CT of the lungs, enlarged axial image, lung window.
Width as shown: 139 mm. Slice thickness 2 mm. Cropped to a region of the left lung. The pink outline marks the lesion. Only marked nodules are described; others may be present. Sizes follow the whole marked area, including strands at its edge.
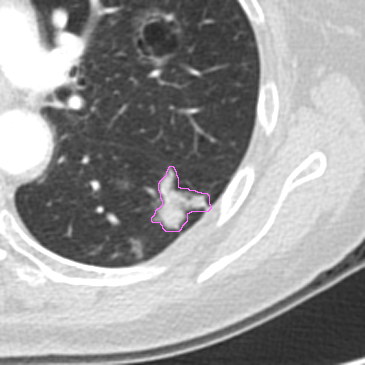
- Findings: A solid pulmonary nodule is seen in the left lung, against the costal pleura; it measures about 24 x 22 mm on this slice.
- Appearance: It is of uniform soft-tissue density and hides the vessels within it.
- Impression: 24 mm solid pulmonary nodule in the left lung.